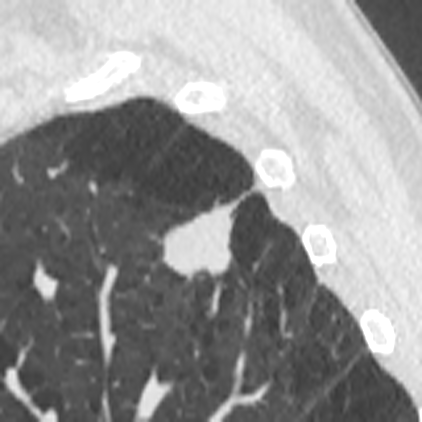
CT of the lungs, targeted sagittal reformat, lung window settings.
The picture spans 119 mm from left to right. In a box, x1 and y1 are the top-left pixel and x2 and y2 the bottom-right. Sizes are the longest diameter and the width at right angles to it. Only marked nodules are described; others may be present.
On this image: There is a solid mass in the lung, measuring about 25 by 19 mm. Position: x1=165 y1=204 x2=234 y2=274.